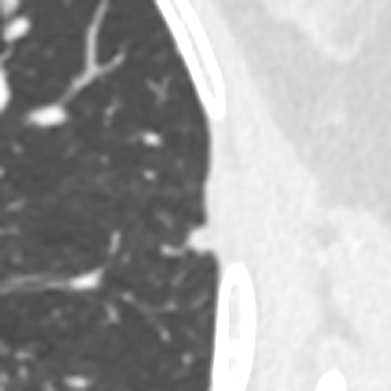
CT of the chest, six magnified axial slices from top to bottom, lung window (level -600, width 1500 HU).
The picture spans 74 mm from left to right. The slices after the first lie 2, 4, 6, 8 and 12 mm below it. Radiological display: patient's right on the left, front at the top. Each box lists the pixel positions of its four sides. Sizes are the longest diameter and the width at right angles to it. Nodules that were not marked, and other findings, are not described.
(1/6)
A solid nodule is seen in the lung; it measures about 5 mm on this slice. It lies within left=194, top=229, right=211, bottom=252.
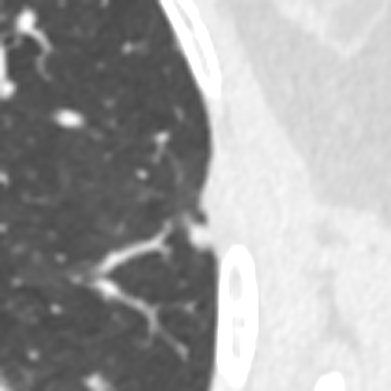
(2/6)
There is a solid nodule in the lung, measuring about 5 mm. Location on the image: left=190, top=227, right=215, bottom=248.
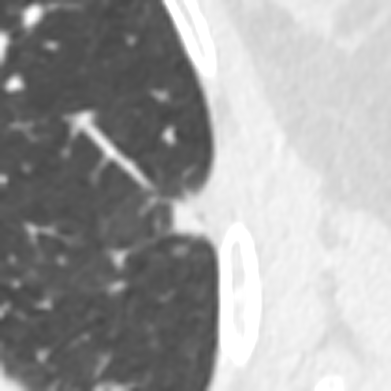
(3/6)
This slice shows a solid nodule of about 8 x 6 mm in the lung. It lies within left=175, top=201, right=208, bottom=237.
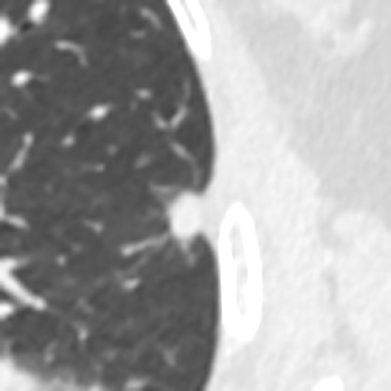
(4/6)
This slice shows a solid nodule of about 8 x 6 mm in the lung. Position: left=179, top=197, right=208, bottom=237.
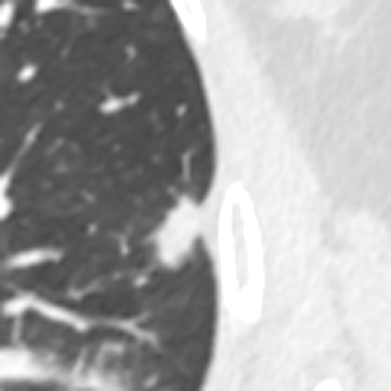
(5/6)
There is a solid nodule in the lung, measuring about 11 x 7 mm. Location on the image: left=160, top=201, right=200, bottom=258.
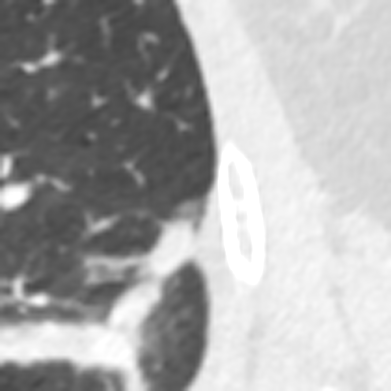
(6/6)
A solid nodule is seen in the lung; it measures about 12 x 8 mm on this slice. Position: left=145, top=223, right=199, bottom=278.
Conclusion: Solid nodule in the lung, up to 12 mm on these images.